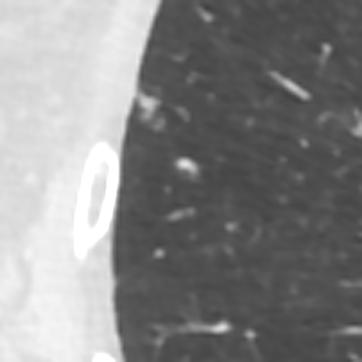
CT of the chest, targeted axial slice, lung window settings.
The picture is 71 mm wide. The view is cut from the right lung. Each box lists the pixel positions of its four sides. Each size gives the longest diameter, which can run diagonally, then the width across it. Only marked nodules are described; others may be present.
Description: There is a solid lung nodule in the right lung, measuring about 4 mm. It is larger on the slices above. It lies within left=143, top=97, right=159, bottom=112.